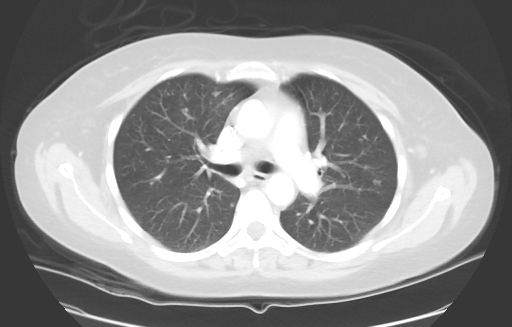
CT of the chest, transverse slice, lung window.
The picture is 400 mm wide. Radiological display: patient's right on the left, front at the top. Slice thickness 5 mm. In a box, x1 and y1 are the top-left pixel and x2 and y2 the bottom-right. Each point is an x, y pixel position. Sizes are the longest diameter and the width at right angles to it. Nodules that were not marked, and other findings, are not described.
Findings: Four nodules are seen on this slice. (1) 7 x 4 mm lung nodule in the right mid zone, anterior, within x1=212 y1=92 x2=221 y2=97. (2) 4 mm lung nodule in the mid zone of the right lung, posterior, abutting the mediastinal or hilar structures, at (232, 205). (3) 4 x 2 mm lung nodule in the left mid zone, surrounded by aerated lung, at (360, 140). (4) Lung nodule, 7 x 5 mm, in the left mid zone, within x1=372 y1=179 x2=381 y2=185.
Impression: Four pulmonary nodules in both lungs, the largest 7 mm on this slice.